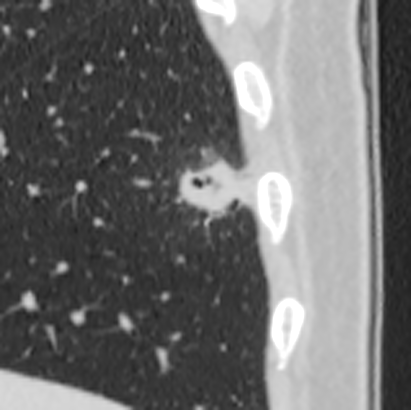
Chest CT, enlarged sagittal reformatted image, lung window (level -450, width 1500 HU).
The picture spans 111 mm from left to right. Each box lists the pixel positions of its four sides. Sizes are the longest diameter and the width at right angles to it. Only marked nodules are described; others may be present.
- Findings: There is a solid nodule in the lung, measuring about 19 x 15 mm.
- Position: left=180, top=163, right=245, bottom=213.